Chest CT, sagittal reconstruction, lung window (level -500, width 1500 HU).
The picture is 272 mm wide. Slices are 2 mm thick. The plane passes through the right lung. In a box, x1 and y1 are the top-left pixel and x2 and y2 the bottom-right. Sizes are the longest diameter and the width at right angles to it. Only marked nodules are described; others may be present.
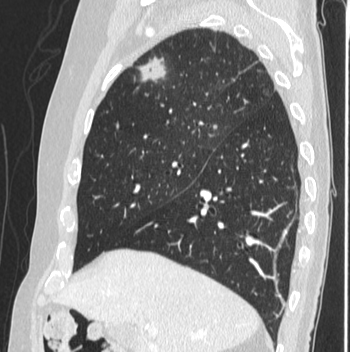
Findings: Solid lung nodule in the right upper lobe, anteriorly, about 24 by 18 mm. It lies within x1=140 y1=60 x2=165 y2=81.
Impression: 24 mm solid lung nodule in the right upper lobe.